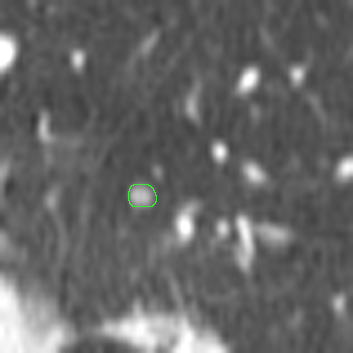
Chest CT, targeted sagittal reconstruction, lung window.
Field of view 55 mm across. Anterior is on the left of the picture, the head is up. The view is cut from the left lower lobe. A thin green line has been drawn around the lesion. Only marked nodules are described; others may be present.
Findings: A pulmonary nodule is seen in the left lower lobe; it measures about 0.4 x 0.4 cm on this plane.